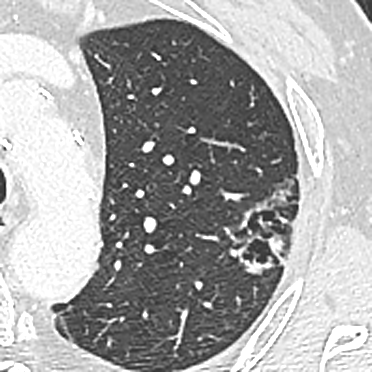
CT of the lungs, series of five enlarged axial images, cranial to caudal, lung window (level -600, width 1600 HU).
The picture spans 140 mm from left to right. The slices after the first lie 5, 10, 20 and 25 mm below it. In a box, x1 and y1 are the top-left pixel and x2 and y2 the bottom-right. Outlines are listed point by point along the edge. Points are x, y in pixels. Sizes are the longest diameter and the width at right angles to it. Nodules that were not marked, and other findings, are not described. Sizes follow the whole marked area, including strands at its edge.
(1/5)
Two nodules are seen on this slice. (1) Nodule, 21 x 17 mm, within x1=230 y1=230 x2=283 y2=276. (2) Elongated, band-like lesion, 26 x 8 mm, outline 293,181 284,181 273,198 257,204 255,208 248,211 243,220 243,226 254,212 265,212 279,205 287,205 287,199 293,195.
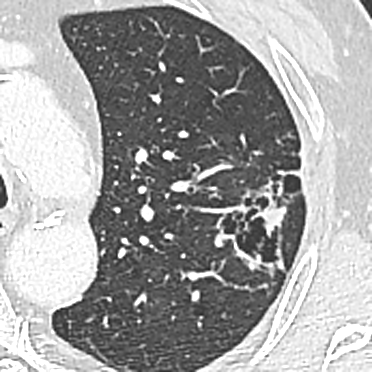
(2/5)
This slice shows a mass of about 38 x 22 mm in the lung. Position: x1=232 y1=179 x2=287 y2=278.
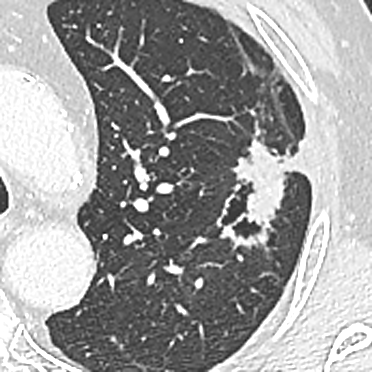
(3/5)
Mass in the lung, about 48 x 27 mm. Its bounding box is x1=220 y1=138 x2=306 y2=250.
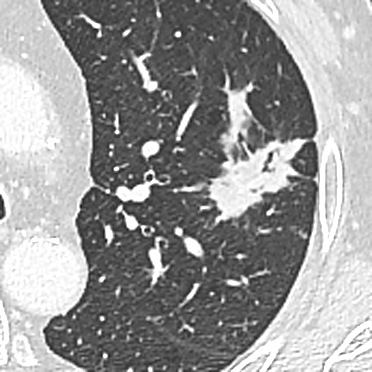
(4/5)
An irregular mass is seen in the lung; it measures about 56 x 36 mm on this slice. Its outline runs through 229,79 230,127 219,139 226,159 209,189 217,227 302,177 294,159 309,141 241,147 255,87 233,90.
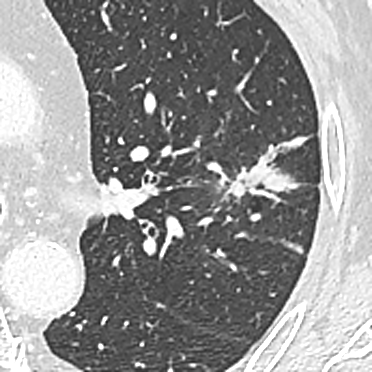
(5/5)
There is a mass in the lung, measuring about 38 x 20 mm. Outline: 311,137 299,135 272,144 249,171 243,166 228,192 237,203 260,185 277,195 296,192 302,183 274,163 278,156 302,149.
Impression: These slices show multiple lesions.